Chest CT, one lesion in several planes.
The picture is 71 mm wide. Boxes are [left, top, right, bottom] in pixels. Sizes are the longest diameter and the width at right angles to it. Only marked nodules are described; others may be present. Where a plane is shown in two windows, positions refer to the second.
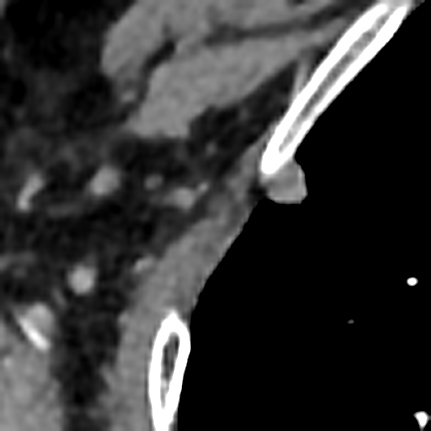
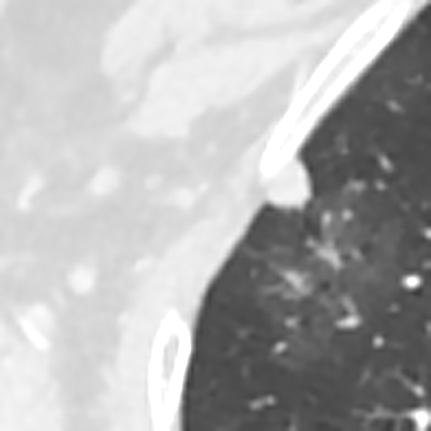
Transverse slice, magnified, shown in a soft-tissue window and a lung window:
This slice shows a solid lesion of about 7 mm in the lung, against the costal pleura. It is dense throughout, with no ground-glass part. Location on the image: [273, 165, 311, 206].
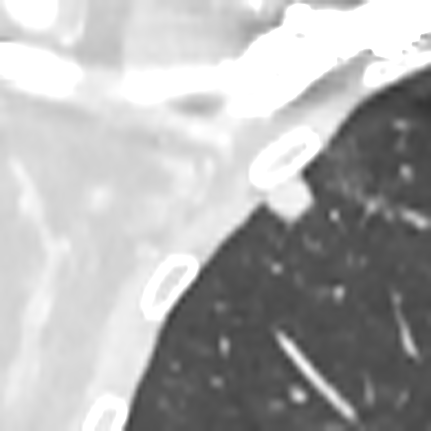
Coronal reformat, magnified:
Solid lesion in the lung, about 6 mm. It lies within [274, 189, 308, 218].
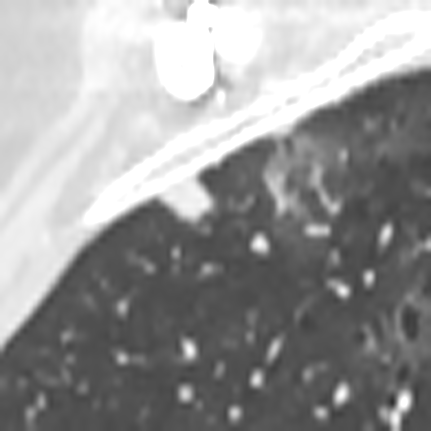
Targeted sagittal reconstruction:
There is a solid lesion in the lung, measuring about 6 mm. Location on the image: [170, 189, 205, 218].
Summary: Solid lesion in the lung. It has a volume of about 130 mm³ and a craniocaudal extent of 5 mm.